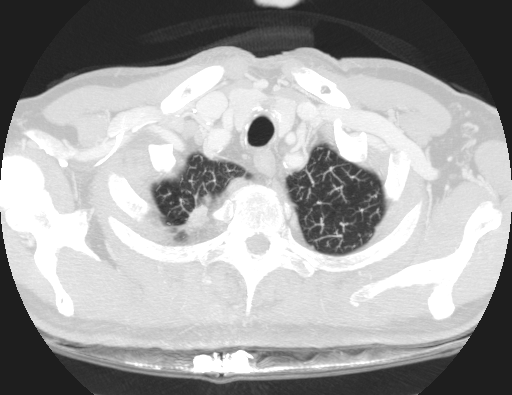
Thoracic CT with intravenous contrast, 9 mm axial MIP, lung window settings.
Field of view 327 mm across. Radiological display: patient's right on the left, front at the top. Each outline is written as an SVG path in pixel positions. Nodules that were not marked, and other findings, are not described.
- Findings: This projection shows a solid nodule of about 23 by 14 mm in the right upper lobe, posterior.
- Position: Its edge follows M205 203H201L190 212L187 223L181 229L193 233L211 222L209 217L211 215L209 214L210 210Z.